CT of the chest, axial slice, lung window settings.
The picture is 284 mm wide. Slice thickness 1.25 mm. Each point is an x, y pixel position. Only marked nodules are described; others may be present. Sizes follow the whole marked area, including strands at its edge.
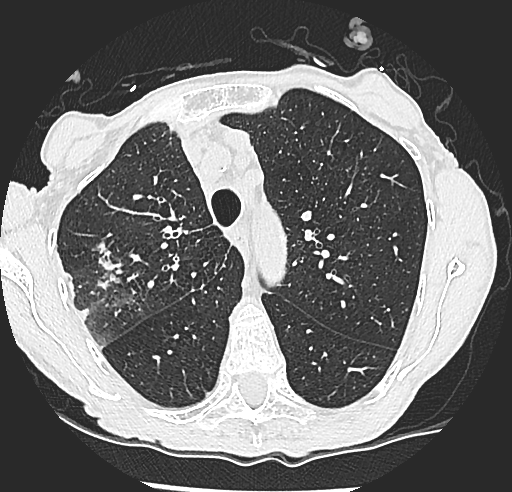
At least three nodules are seen on this slice. (1) Band-like opacity, 17 by 4 mm, in the right lung, abutting the pleura, at (69, 276). (2) Solid lesion, 9 by 6 mm, in the right lung, in contact with the chest wall pleura, at (83, 314). (3) Cluster of touching nodules or irregular nodule, 26 by 15 mm, in the right lung, at (105, 263).